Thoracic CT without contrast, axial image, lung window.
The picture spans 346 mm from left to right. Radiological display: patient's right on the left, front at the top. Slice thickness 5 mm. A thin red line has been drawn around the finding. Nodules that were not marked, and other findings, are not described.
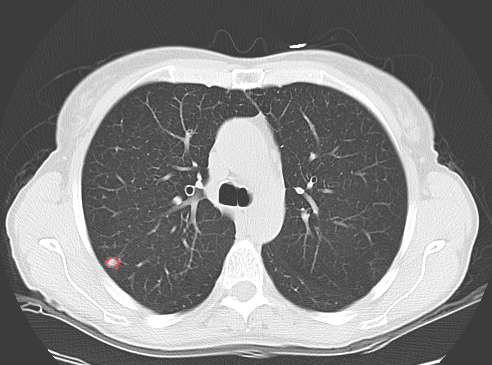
An oval nodule is seen in the right lung, posterior, subpleural; it measures about 0.8 x 0.6 cm on this slice.